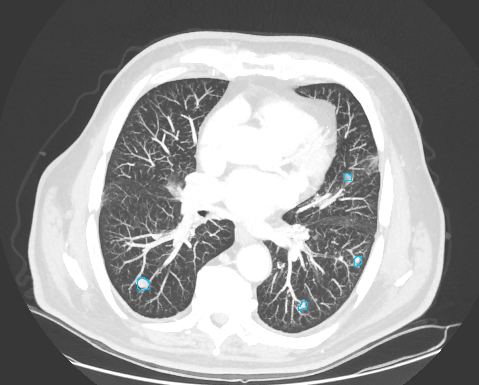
CT of the lungs, axial MIP over 10 mm, lung window (level -600, width 1500 HU).
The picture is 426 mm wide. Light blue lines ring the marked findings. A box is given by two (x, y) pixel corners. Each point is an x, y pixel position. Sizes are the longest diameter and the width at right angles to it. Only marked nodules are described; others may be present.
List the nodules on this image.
Four nodules are seen on this projection. (1) 1.1 x 1.0 cm solid nodule in the mid zone of the right lung, posterior, within (138, 278)-(148, 289). (2) Nodule, 0.8 x 0.6 cm, in the left mid lung, posterior, within (299, 302)-(306, 309). (3) Nodule, 0.6 x 0.5 cm, in the left mid lung, at (347, 177). (4) 0.8 x 0.5 cm nodule in the left mid zone, at (358, 260).